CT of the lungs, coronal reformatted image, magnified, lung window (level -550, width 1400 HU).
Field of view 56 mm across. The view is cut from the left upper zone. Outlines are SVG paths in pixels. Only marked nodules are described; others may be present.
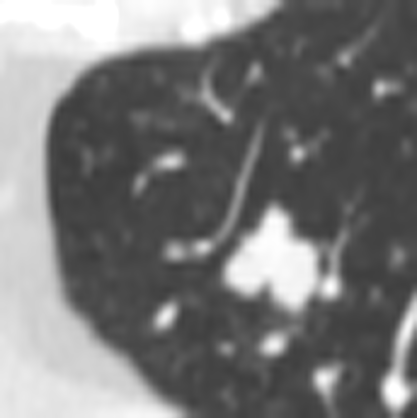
A solid nodule is seen in the left upper zone; it measures about 1.3 x 1.2 cm on this plane. It is of uniform soft-tissue density and hides the vessels within it. Outline: M270 214L248 235L232 275L242 287L269 281L280 305H301L313 284L315 253L295 237L286 214Z.